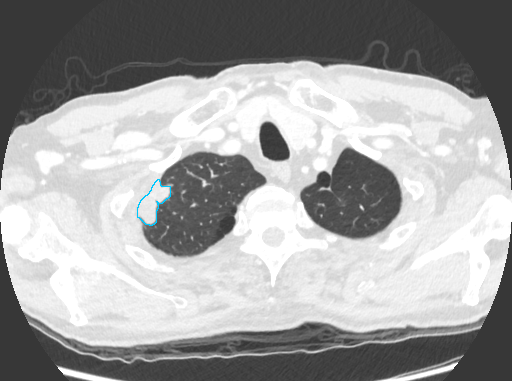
Thoracic CT, transverse slice, lung window (level -600, width 1500 HU).
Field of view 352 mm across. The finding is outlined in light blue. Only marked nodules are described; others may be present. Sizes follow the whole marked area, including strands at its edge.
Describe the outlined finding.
There is a solid mass in the right upper lobe, measuring about 31 x 20 mm.